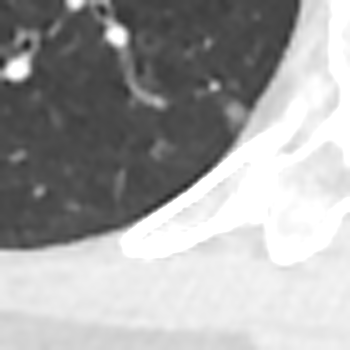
CT of the chest, series of three enlarged axial images, cranial to caudal, lung window settings.
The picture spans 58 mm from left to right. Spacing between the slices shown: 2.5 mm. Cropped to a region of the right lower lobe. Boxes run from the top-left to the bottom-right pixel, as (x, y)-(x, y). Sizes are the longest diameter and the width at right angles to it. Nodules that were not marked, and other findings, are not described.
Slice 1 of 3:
Solid nodule in the right lower lobe, about 5 mm. Location on the image: (225, 100)-(254, 124).
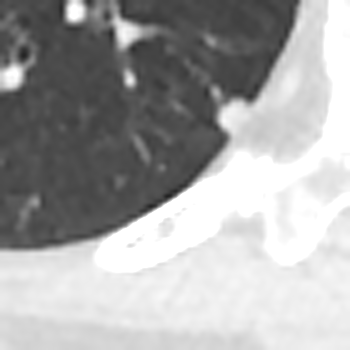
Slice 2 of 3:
A solid nodule is seen in the right lower lobe; it measures about 6 mm on this slice. It is of uniform soft-tissue density and hides the vessels within it. It lies within (220, 100)-(252, 134).
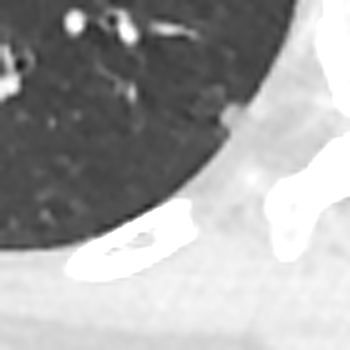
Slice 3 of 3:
There is a solid nodule in the right lower lobe, measuring about 5 mm. Location on the image: (220, 105)-(247, 129).
Impression: Solid nodule in the right lower lobe. It measures 6 mm on its widest slice and 6 mm from top to bottom, volume about 120 mm³.